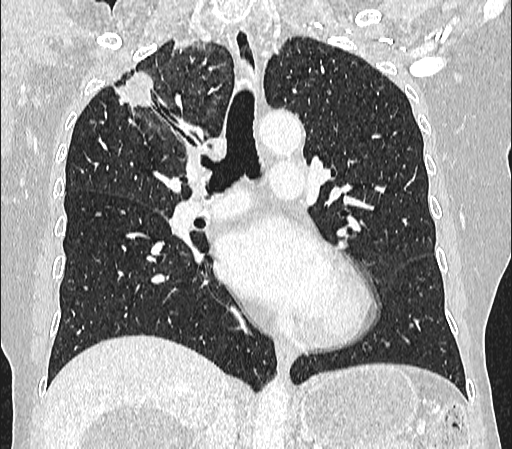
CT of the chest, coronal reformat, lung window.
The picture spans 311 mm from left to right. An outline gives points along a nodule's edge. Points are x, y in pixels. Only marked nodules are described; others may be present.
FINDINGS: Solid nodule in the upper zone of the right lung, about 2.3 x 2.2 cm. Outline: 146,72 136,72 132,78 129,78 126,84 117,89 117,92 124,97 129,106 136,106 137,104 151,102 150,91 153,89 153,80.
Conclusion: Solid nodule in the right upper zone, 2.3 cm.